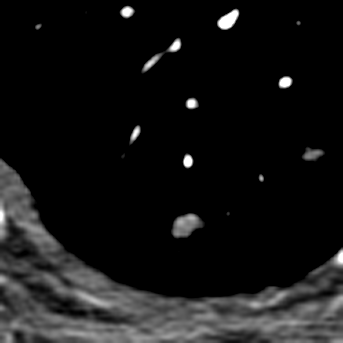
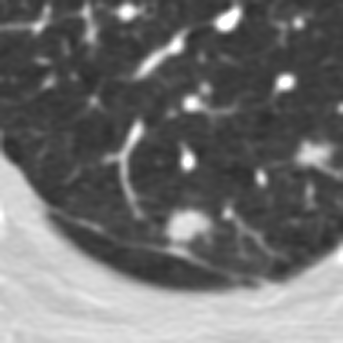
Thoracic CT, enlarged axial slice, mediastinal window, then lung window.
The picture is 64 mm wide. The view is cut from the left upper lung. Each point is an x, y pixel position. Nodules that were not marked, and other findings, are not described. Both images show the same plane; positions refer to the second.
Findings: A solid lung nodule is seen in the left upper zone, peripheral; it measures about 0.8 x 0.6 cm on this slice. It is dense throughout, with no ground-glass part. Distance to the pleura is about 9 mm. It lies at (186, 227).
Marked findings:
Solid lung nodule in the left upper lung, 0.8 cm.